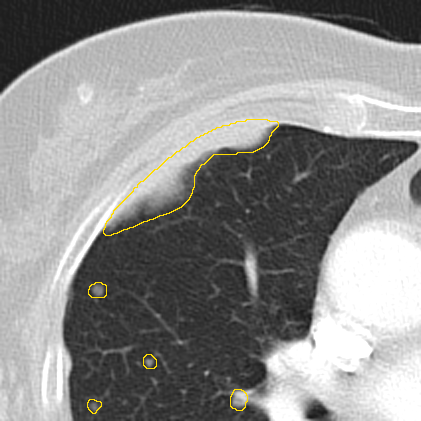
Thoracic CT, enlarged transverse slice, lung window (level -450, width 1500 HU).
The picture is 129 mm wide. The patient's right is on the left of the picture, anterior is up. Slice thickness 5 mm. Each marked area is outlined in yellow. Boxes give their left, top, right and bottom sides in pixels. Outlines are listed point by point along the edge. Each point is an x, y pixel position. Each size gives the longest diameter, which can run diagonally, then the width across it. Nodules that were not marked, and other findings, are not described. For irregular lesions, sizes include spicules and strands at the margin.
FINDINGS: At least five lesions are seen on this slice. (1) Nodule, 3 mm, subpleural, within left=89, top=401, right=99, bottom=411. (2) Nodule, 5 mm, peripheral, outline (91, 287) (92, 295) (104, 294) (104, 286) (96, 284). (3) Nodule, 4 mm, surrounded by aerated lung, within left=145, top=356, right=154, bottom=366. (4) 62 x 14 mm elongated, band-like lesion, outline (276, 123) (237, 123) (197, 139) (135, 189) (115, 211) (105, 232) (116, 231) (180, 205) (190, 192) (192, 175) (201, 162) (213, 152) (252, 150) (262, 145). (5) Nodule, 5 mm, within left=232, top=391, right=245, bottom=408.
Impression: Multiple pulmonary lesions, up to 62 mm here.